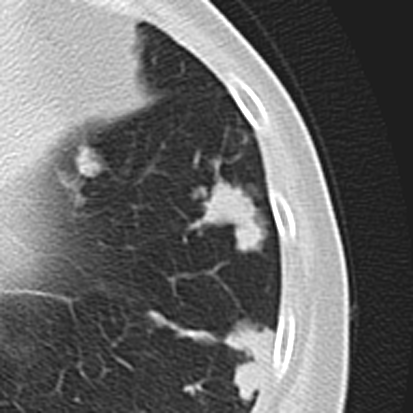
CT of the lungs, targeted transverse slice, lung window (level -450, width 1500 HU).
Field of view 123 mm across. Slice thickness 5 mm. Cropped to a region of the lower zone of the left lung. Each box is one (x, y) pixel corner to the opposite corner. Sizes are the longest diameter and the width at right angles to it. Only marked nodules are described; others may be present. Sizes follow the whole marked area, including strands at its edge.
Findings: At least three nodules are seen on this slice. (1) 10 x 9 mm lung nodule in the left lung, within (75, 146) to (104, 178). (2) 28 x 16 mm cluster of touching nodules or irregular nodule in the lower zone of the left lung, within (192, 181) to (270, 253). (3) Solid lung nodule, 26 x 15 mm, in the left lung, within (224, 318) to (274, 406).
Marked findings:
Multiple pulmonary nodules, up to 28 mm here.